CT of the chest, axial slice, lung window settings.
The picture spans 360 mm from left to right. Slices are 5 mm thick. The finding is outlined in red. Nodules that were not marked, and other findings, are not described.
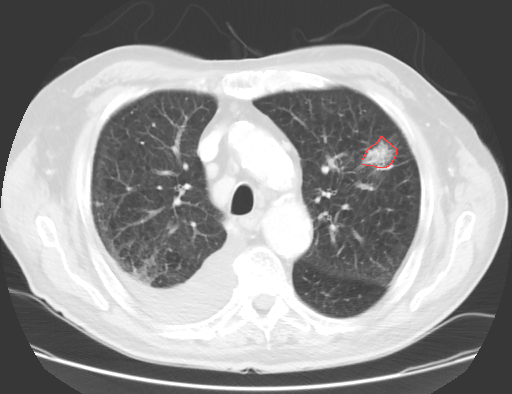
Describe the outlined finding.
Solid mass in the left upper lobe, about 26 by 20 mm.